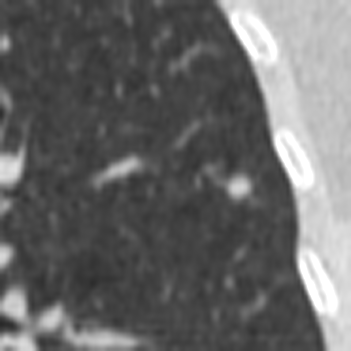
Thoracic CT, enlarged coronal reconstruction, lung window settings.
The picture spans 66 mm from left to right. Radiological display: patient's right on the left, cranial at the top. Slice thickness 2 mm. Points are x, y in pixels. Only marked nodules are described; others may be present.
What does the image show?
There is a nodule in the lung, measuring about 5 mm.
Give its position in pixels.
Position: (241, 185).